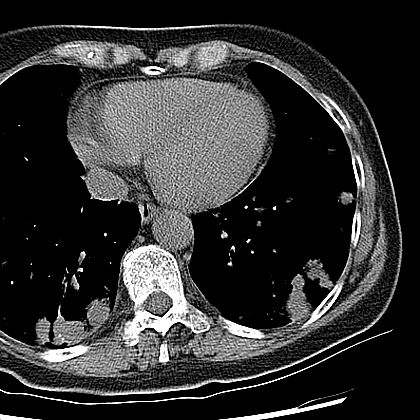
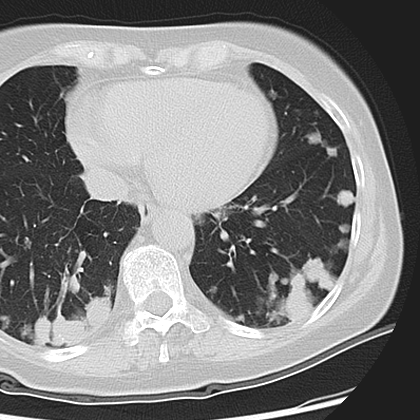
Chest CT, axial slice, magnified, mediastinal window, then lung window.
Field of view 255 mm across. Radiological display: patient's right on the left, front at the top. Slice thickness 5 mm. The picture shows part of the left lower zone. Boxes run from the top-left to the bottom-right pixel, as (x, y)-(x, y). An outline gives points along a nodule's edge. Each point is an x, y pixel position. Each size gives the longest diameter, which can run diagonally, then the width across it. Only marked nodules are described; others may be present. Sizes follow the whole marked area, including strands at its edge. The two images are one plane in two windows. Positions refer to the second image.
Findings: At least eight lesions are seen on this slice. (1) 64 x 26 mm irregular mass or group of merging nodules, outline (112, 286) (104, 286) (106, 295) (88, 304) (82, 320) (39, 317) (33, 333) (26, 325) (19, 335) (35, 345) (75, 346) (88, 340) (111, 313). (2) 8 x 6 mm pulmonary nodule in the left lung, within (207, 286)-(219, 293). (3) 6 mm pulmonary nodule in the left lung, within (236, 313)-(245, 322). (4) 6 mm pulmonary nodule in the left lung, within (266, 90)-(277, 100). (5) Irregular mass or group of merging nodules, 54 x 32 mm, in the left lower lung, in contact with the chest wall pleura, within (255, 259)-(335, 321). (6) 23 x 10 mm cluster of touching nodules or irregular nodule in the left lung, outline (307, 135) (309, 144) (324, 145) (325, 151) (329, 156) (337, 157) (337, 149) (328, 148) (327, 140) (325, 138) (321, 138) (320, 132) (311, 132). (7) 11 x 10 mm pulmonary nodule in the left lung, within (339, 191)-(355, 207). (8) 6 mm pulmonary nodule in the left lung, within (341, 225)-(350, 233).
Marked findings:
Multiple pulmonary lesions, up to 64 mm here.